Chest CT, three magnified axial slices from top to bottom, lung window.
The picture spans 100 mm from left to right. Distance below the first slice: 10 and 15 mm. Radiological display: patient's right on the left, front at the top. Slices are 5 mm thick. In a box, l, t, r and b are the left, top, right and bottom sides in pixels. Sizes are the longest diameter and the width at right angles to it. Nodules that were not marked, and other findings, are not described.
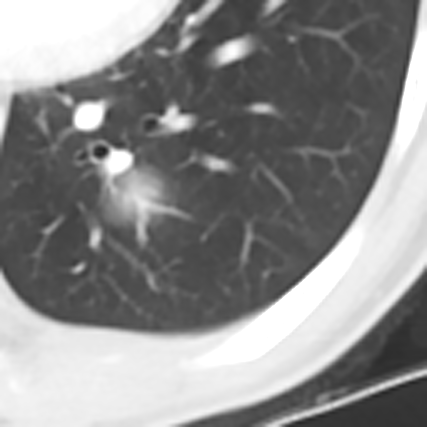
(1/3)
A solid nodule is seen in the lung; it measures about 14 x 12 mm on this slice. Location on the image: l=110, t=170, r=166, b=226.
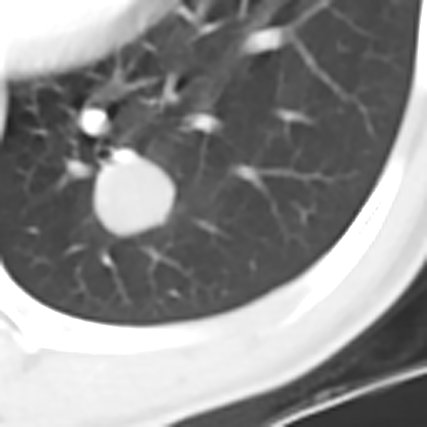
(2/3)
Rounded solid nodule in the lung, away from the chest wall, about 20 x 19 mm. It lies within l=95, t=157, r=172, b=239.
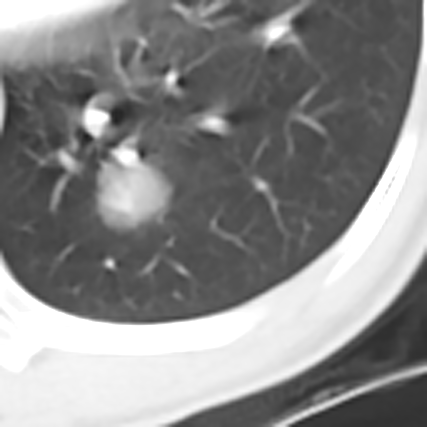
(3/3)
Solid nodule in the lung, away from the chest wall, about 18 x 18 mm. It lies within l=94, t=157, r=169, b=229.
Summary: Solid nodule in the lung, up to 20 mm on these images.